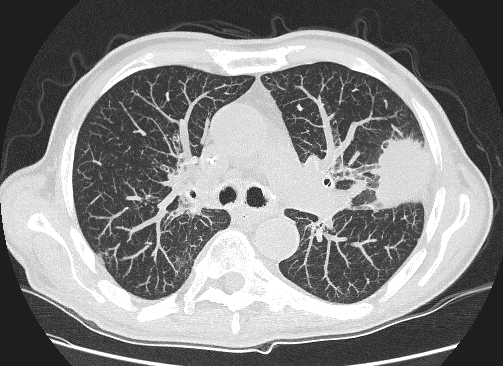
CT of the chest, axial MIP over 9 mm, lung window settings.
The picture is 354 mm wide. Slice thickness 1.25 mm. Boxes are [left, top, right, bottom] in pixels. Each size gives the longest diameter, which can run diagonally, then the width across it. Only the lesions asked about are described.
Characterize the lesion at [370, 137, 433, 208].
Solid mass in the left lung, about 5.4 x 4.5 cm.